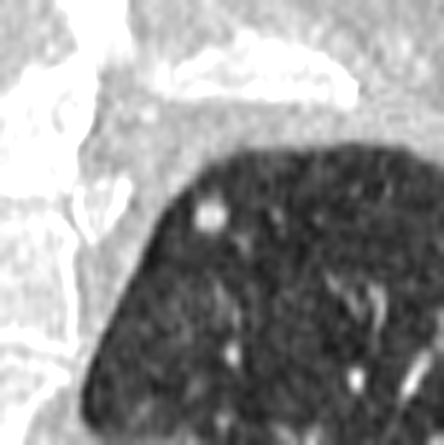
Thoracic CT, magnified coronal reformatted image, lung window (level -450, width 1500 HU).
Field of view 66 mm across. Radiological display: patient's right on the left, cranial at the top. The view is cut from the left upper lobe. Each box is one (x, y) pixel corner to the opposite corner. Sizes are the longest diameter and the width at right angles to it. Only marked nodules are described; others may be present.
Pulmonary nodule in the left upper lobe, about 7 by 5 mm. It lies within (197, 196) to (232, 235).